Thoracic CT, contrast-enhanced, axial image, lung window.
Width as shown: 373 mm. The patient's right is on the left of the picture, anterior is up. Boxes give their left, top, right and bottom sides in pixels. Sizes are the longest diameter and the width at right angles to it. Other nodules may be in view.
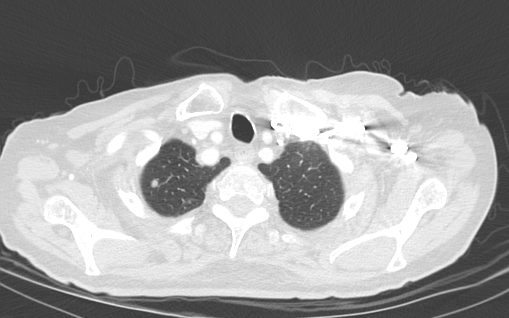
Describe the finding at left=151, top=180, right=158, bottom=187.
Solid nodule in the right upper lobe, subpleural, about 7 by 5 mm.